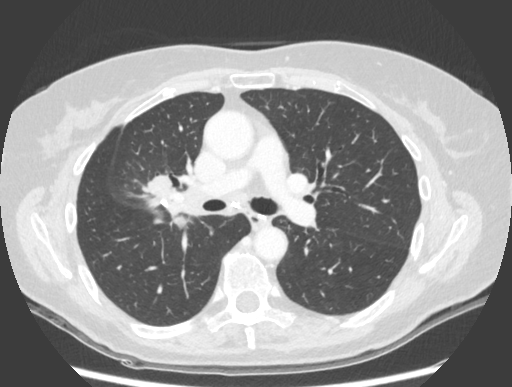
Chest CT, contrast-enhanced, whole-chest slice followed by magnified views.
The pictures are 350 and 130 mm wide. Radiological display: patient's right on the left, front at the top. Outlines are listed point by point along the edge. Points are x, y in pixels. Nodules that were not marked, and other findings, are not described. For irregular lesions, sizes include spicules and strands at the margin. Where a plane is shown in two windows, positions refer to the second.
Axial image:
There is an irregularly shaped solid mass in the right mid lung, abutting the mediastinal or hilar structures, measuring about 4.0 x 2.4 cm. Outline: 157,176 143,187 141,196 149,207 165,199 173,221 182,229 186,219 177,215 184,212 184,207 169,198 175,189 168,175.
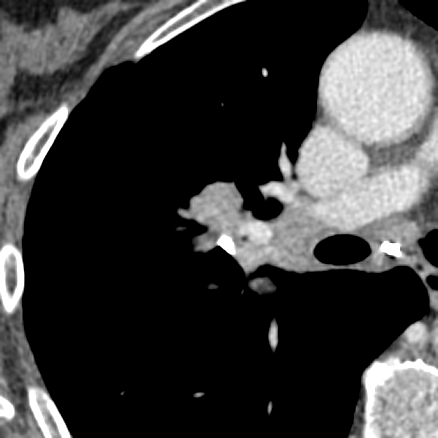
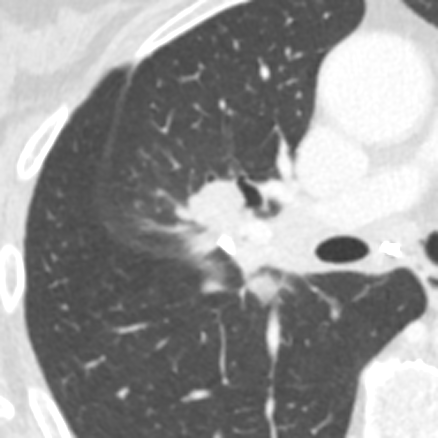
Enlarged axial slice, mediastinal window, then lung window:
A lobulated or irregular solid mass is seen in the right mid zone, against the mediastinum or hilum; it measures about 4.0 x 2.4 cm on this slice. On the soft-tissue window it remains visible, about 60 HU. Outline: 211,182 178,208 173,229 192,255 229,237 247,287 268,305 278,282 258,272 273,266 273,254 239,234 252,212 236,180.
IMPRESSION: Solid mass in the mid zone of the right lung, up to 4.0 cm on these images.